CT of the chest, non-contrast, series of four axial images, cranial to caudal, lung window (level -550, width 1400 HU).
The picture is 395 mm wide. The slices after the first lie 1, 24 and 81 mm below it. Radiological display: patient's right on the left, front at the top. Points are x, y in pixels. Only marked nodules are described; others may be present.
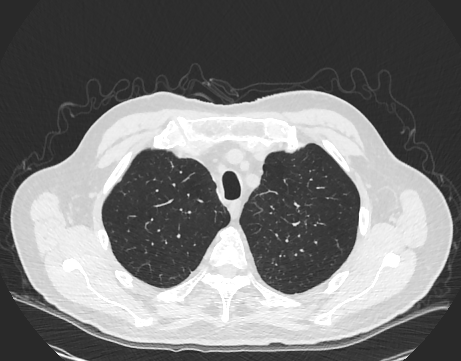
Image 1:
No nodule is marked on this slice.
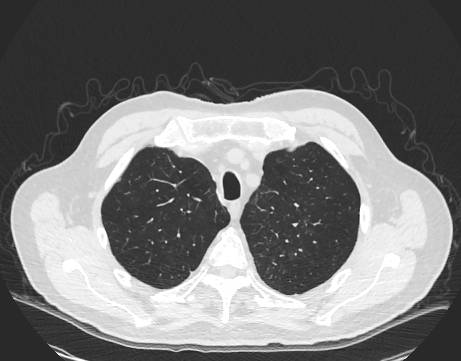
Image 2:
No nodule is marked on this slice.
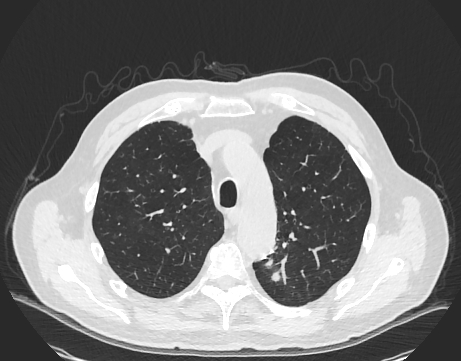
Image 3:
An ovoid solid nodule is seen in the left lung, posterior, surrounded by aerated lung; it measures about 7 x 5 mm on this slice. It is of uniform soft-tissue density and hides the vessels within it. Position: (276, 276).
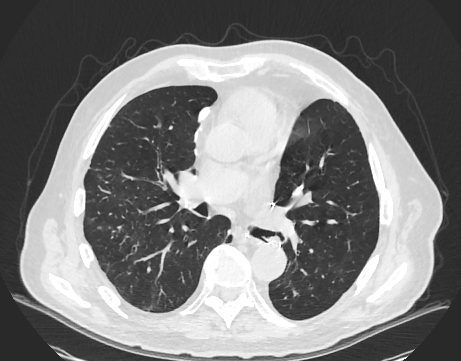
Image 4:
Nodule in the left lung, posterior, away from the chest wall, about 5 x 3 mm. Location on the image: (295, 292).
Conclusion: Two nodules are seen on these slices in the left lung.